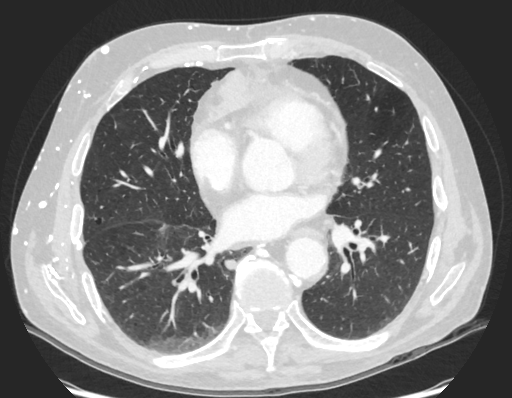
Thoracic CT, axial image, lung window (level -500, width 1500 HU).
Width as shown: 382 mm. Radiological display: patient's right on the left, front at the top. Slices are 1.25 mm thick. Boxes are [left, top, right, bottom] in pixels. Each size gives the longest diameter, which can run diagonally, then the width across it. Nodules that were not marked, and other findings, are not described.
This slice shows a round solid pulmonary nodule of about 8 mm in the right lung. It is of uniform soft-tissue density and hides the vessels within it. Position: [226, 261, 236, 269].